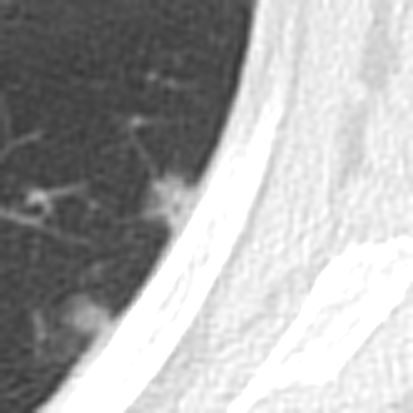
Chest CT, magnified transverse slice, lung window (level -600, width 1500 HU).
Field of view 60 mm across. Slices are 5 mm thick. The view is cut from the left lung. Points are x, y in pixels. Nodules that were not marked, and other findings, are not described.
Description: This slice shows two pulmonary nodules. (1) Nodule, 6 mm, in the left lung, at (87, 319). (2) 7 mm nodule in the left lung, at (170, 198).
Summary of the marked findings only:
Two pulmonary nodules, the largest 7 mm on this slice.